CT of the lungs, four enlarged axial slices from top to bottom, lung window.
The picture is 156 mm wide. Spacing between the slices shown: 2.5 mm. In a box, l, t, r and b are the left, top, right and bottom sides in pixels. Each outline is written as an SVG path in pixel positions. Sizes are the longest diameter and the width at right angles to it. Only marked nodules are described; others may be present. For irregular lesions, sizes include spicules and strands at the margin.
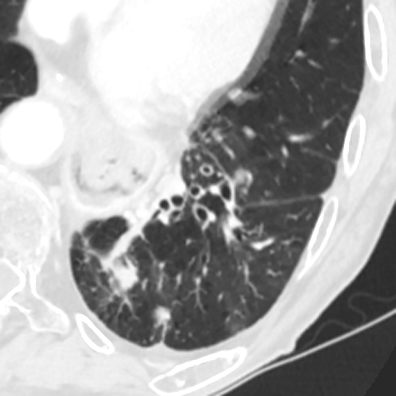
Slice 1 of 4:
This slice shows at least two nodules. (1) Cluster of touching nodules or irregular nodule, 2.8 x 1.6 cm, outline M142 223L130 226L101 259L103 270L116 276L125 291L138 280L137 266L130 255H126L124 267L112 261L135 236L146 240L140 231Z. (2) 1.0 x 0.7 cm solid nodule, within l=154, t=306, r=170, b=328.
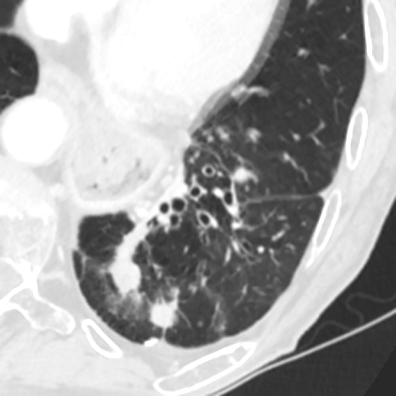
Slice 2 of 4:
This slice shows at least two lesions. (1) Irregular mass or group of merging nodules, 3.0 x 1.5 cm, outline M143 221L138 228L124 235V242L117 246L115 258L106 266V271L123 295L139 284V272L132 264L135 248L150 228Z. (2) Cluster of touching nodules or irregular nodule, 1.7 x 1.3 cm, within l=149, t=288, r=179, b=328.
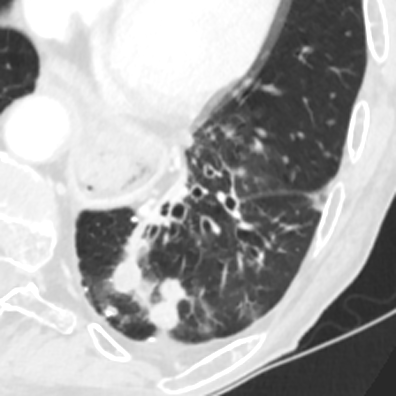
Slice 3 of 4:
An irregular mass or group of merging nodules is seen in the lung; it measures about 4.4 x 3.0 cm on this slice. It is dense throughout, with no ground-glass part. Location on the image: l=113, t=221, r=195, b=330.
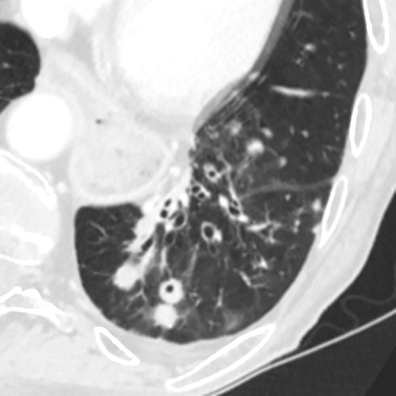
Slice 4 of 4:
This slice shows at least two lesions. (1) 4.0 x 1.4 cm group of merging nodules or irregular mass, within l=115, t=196, r=161, b=291. (2) 2.1 x 1.2 cm irregular nodule or cluster of touching nodules, within l=154, t=279, r=183, b=328.
Conclusion: Multiple pulmonary lesions.